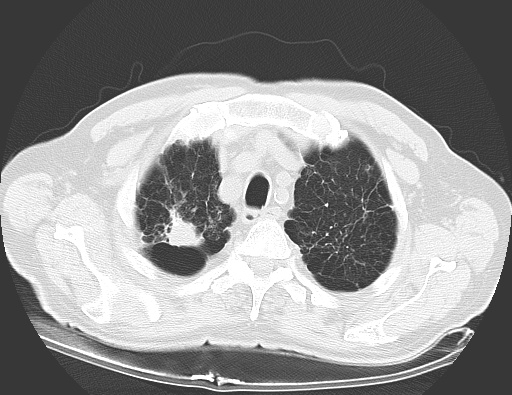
Thoracic CT, series of seven axial images, cranial to caudal, lung window settings.
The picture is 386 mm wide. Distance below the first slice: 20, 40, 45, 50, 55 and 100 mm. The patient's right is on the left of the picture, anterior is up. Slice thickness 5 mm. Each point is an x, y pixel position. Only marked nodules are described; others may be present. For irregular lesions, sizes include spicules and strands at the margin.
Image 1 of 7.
A solid mass is seen in the right upper lung, surrounded by aerated lung; it measures about 3.5 x 2.4 cm on this slice. It lies at (182, 234).
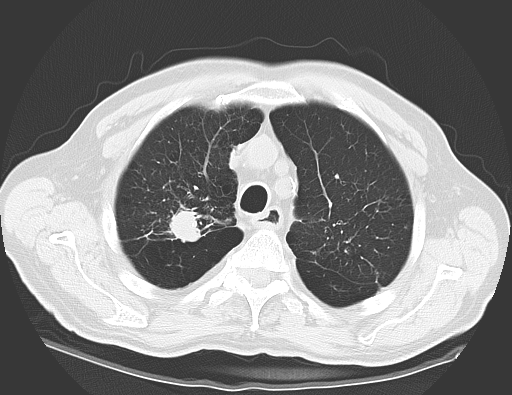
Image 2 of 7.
Solid mass in the right upper zone, surrounded by aerated lung, about 2.7 x 2.6 cm. Location on the image: (184, 225).
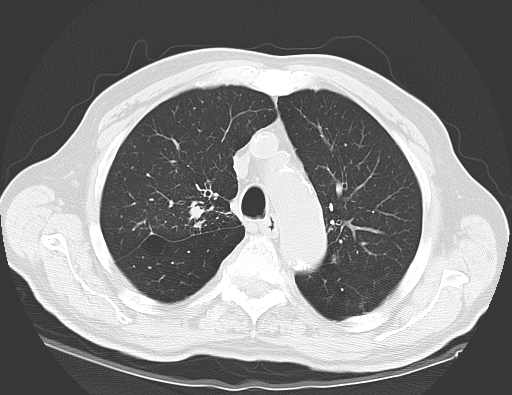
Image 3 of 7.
There is a solid mass in the upper zone of the right lung, measuring about 1.7 x 1.0 cm. It lies at (196, 212).
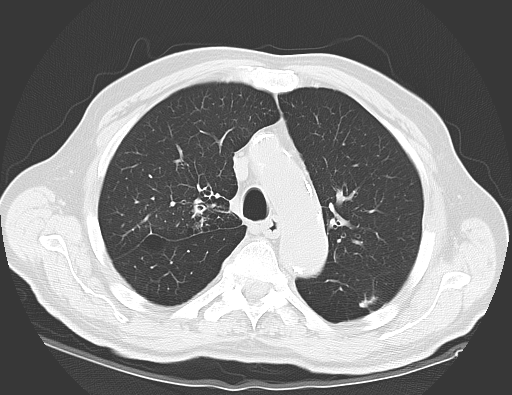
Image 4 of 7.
A solid nodule is seen in the left upper lung, posterior; it measures about 1.5 x 0.7 cm on this slice. Location on the image: (365, 304).
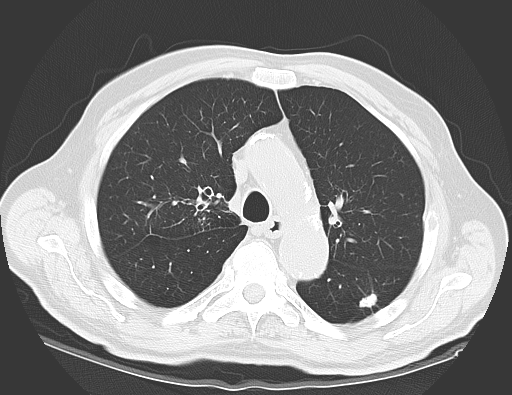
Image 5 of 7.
This slice shows a solid nodule of about 1.5 x 1.1 cm in the left upper lung, posteriorly, subpleural. It is of uniform soft-tissue density and hides the vessels within it. Position: (370, 301).
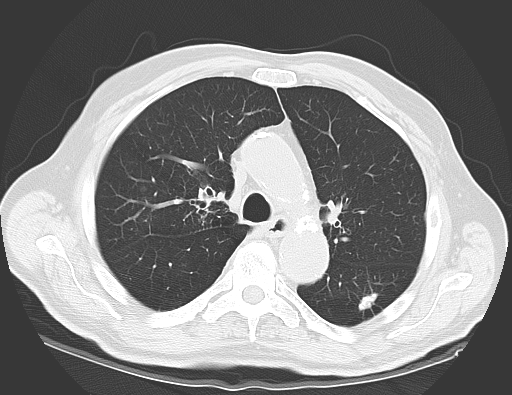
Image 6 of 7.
This slice shows a solid nodule of about 2.0 x 1.0 cm in the upper zone of the left lung, posterior, subpleural. Position: (367, 303).
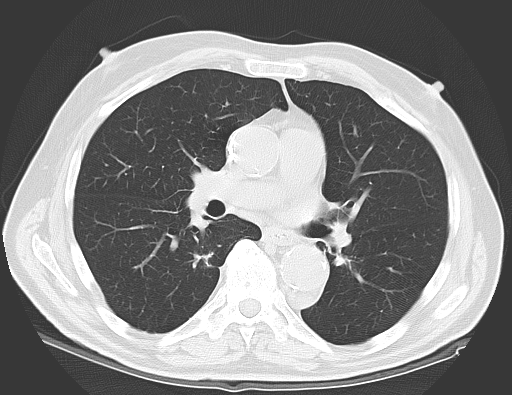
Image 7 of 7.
Nodule in the mid zone of the right lung, about 1.4 x 1.2 cm. It lies at (206, 257).
IMPRESSION: These slices show three lesions in both lungs.